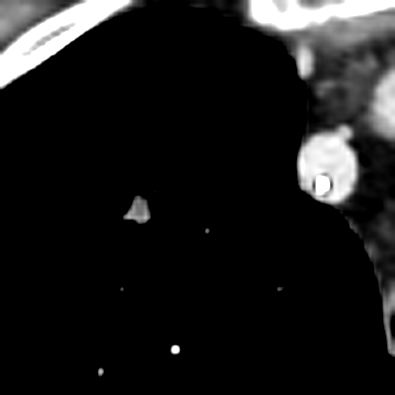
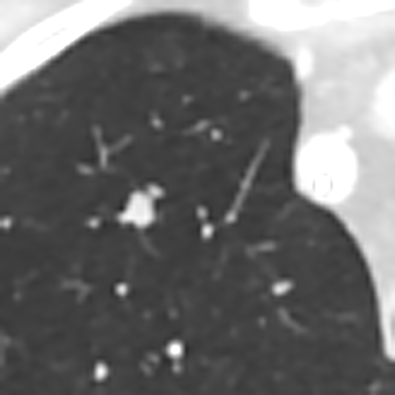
Thoracic CT, transverse slice, magnified, mediastinal window, then lung window.
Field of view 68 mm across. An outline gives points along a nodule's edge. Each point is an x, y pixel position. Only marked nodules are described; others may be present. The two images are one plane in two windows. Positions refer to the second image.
There is a solid nodule in the lung, away from the chest wall, measuring about 7 mm. Outline: 137,193 122,219 151,230 158,222 158,201 151,193.